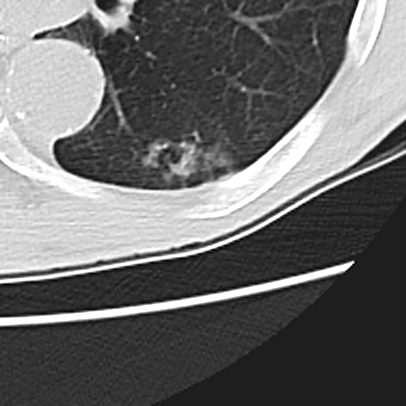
Chest CT, targeted transverse slice, lung window settings.
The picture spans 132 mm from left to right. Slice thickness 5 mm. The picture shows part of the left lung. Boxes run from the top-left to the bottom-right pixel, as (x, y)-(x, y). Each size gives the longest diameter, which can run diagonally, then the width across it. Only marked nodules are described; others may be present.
Description: There is a mass in the left lung, measuring about 27 by 15 mm. Its bounding box is (143, 138)-(226, 178).